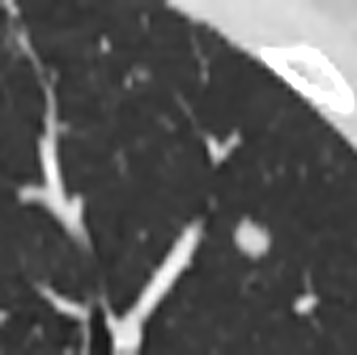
Thoracic CT, magnified coronal reformatted image, lung window.
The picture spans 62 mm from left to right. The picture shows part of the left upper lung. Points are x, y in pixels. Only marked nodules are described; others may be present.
There is a solid nodule in the left upper zone, measuring about 7 mm. Position: (255, 240).